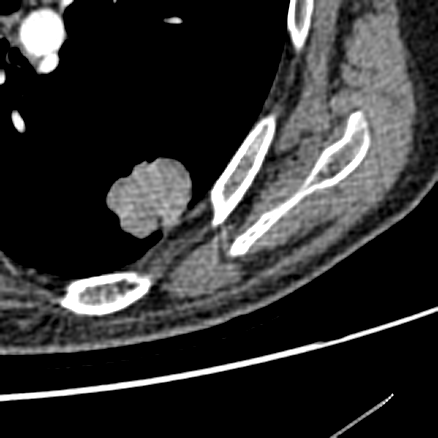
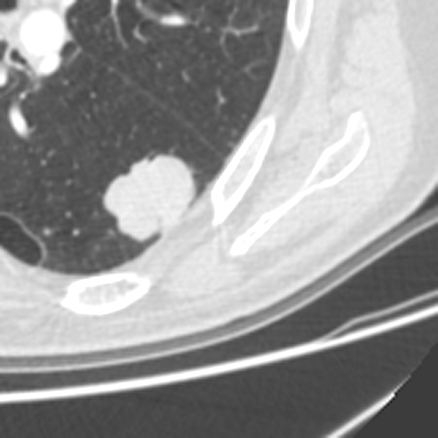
Chest CT, one mass in several planes.
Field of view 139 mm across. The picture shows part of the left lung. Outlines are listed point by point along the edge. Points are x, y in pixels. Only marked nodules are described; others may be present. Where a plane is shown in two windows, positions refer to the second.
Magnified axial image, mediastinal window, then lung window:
A solid mass is seen in the left lung, in contact with the chest wall pleura; it measures about 3.0 x 2.5 cm on this slice. It is of uniform soft-tissue density and hides the vessels within it. It is of soft-tissue attenuation, about 50 HU. Outline: 178,158 142,161 119,178 106,194 106,210 117,219 118,228 134,241 148,241 153,236 165,235 192,208 195,178.
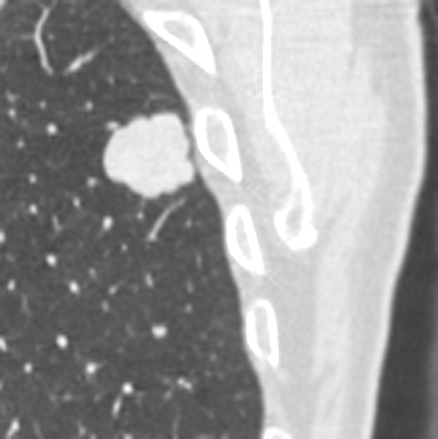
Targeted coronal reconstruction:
It measures about 2.9 x 2.9 cm on this plane. Outline: 177,111 159,111 149,119 137,119 116,131 109,144 108,171 144,197 173,195 184,181 192,179 192,145.
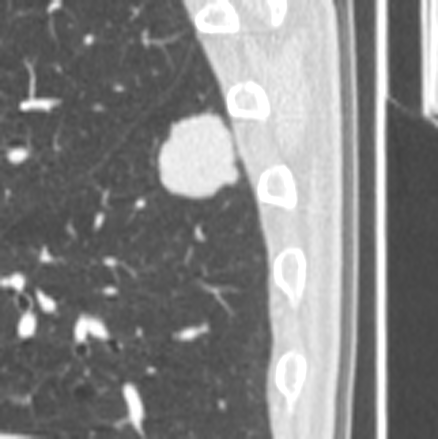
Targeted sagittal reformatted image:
At this level it is about 2.9 x 2.6 cm. Outline: 212,111 205,111 197,118 175,127 159,154 164,180 174,193 185,197 214,197 227,181 234,181 239,175 238,148 233,133.
IMPRESSION: Solid mass in the left lung. It has a volume of about 9.2 mL and a craniocaudal extent of 28 mm.